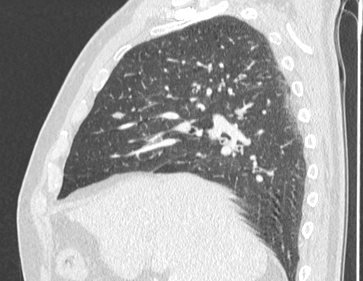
CT of the chest with intravenous contrast, sagittal reconstruction, lung window.
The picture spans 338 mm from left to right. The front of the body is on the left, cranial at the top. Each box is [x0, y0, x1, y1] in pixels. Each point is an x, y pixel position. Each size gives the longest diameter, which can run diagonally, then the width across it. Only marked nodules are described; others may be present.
{"findings": "There are two pulmonary nodules on this plane. (1) 1.2 x 0.5 cm solid nodule in the mid lung, anteriorly, within [112, 112, 124, 117]. (2) Nodule, 0.3 x 0.2 cm, in the lower lung, anterior, at (127, 163).", "impression": "Multiple pulmonary nodules, up to 1.2 cm here."}